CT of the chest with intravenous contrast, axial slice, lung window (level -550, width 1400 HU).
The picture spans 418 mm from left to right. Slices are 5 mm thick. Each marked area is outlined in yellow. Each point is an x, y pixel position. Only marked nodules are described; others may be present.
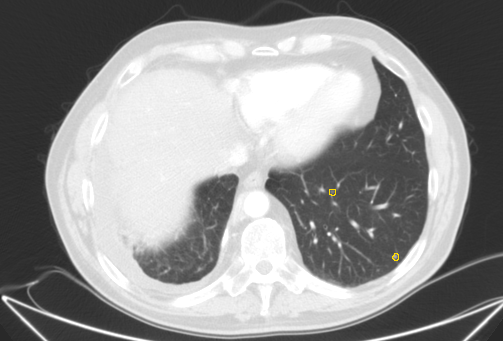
Description: There are two pulmonary nodules on this slice. (1) Nodule, 0.4 x 0.4 cm, in the left lower lung, away from the chest wall, at (332, 192). (2) Nodule, 0.5 x 0.4 cm, in the lower zone of the left lung, posteriorly, subpleural, at (395, 257).
Conclusion: Multiple pulmonary nodules in the left lung, up to 0.5 cm here.